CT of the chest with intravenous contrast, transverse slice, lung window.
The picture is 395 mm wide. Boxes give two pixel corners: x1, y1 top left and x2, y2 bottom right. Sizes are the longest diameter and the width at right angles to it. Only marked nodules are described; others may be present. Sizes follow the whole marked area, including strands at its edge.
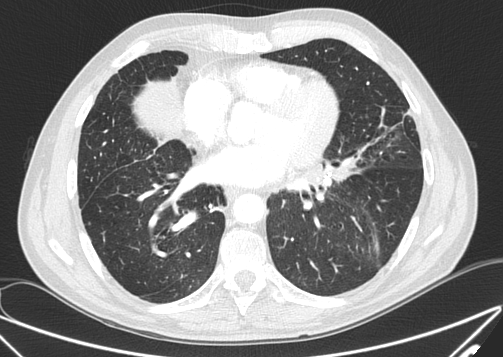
Findings: Solid nodule in the left lung, about 24 by 11 mm. It is of uniform soft-tissue density and hides the vessels within it. Location on the image: x1=332 y1=160 x2=356 y2=181.